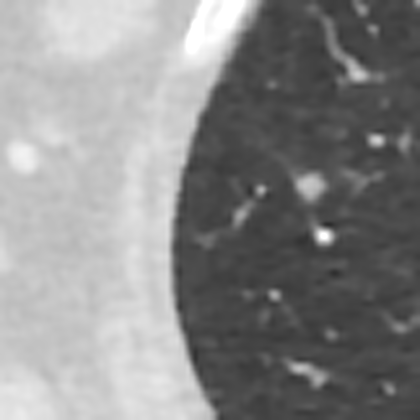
CT of the lungs, magnified axial slice, lung window (level -500, width 1500 HU).
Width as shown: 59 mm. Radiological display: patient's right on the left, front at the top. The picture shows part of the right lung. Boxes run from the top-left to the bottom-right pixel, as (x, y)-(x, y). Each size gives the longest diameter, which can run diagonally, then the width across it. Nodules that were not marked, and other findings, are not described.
This slice shows a solid pulmonary nodule of about 0.4 x 0.3 cm in the right lung. Its bounding box is (297, 176)-(324, 199).